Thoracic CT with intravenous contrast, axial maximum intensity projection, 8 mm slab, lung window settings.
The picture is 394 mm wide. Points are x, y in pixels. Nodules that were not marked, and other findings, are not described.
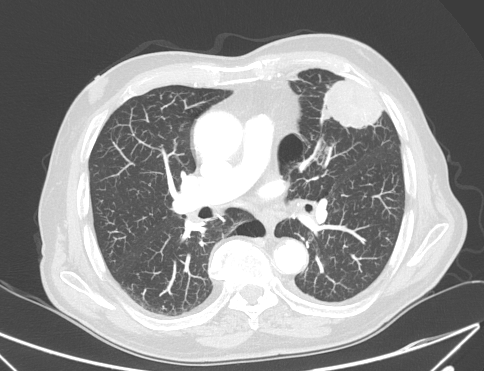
This projection shows a solid mass of about 51 x 42 mm in the mid zone of the left lung, anterior. It lies at (353, 104).